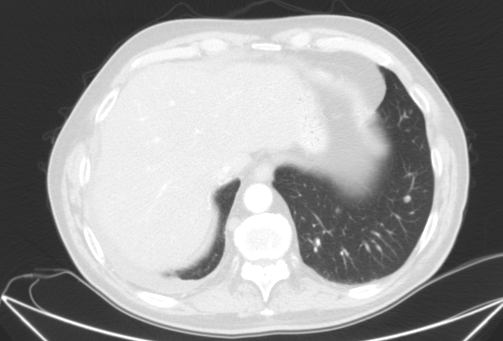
Chest CT, contrast-enhanced, axial image, lung window.
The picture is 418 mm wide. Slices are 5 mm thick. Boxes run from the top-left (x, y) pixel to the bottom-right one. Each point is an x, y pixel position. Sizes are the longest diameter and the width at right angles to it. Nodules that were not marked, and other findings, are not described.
This slice shows three pulmonary nodules. (1) Lung nodule, 4 mm, in the left lower zone, at (338, 210). (2) Lung nodule, 8 by 6 mm, in the lower zone of the left lung, surrounded by aerated lung, within (403, 195) to (411, 202). (3) Lung nodule, 4 mm, in the lower zone of the left lung, anteriorly, subpleural, at (411, 111).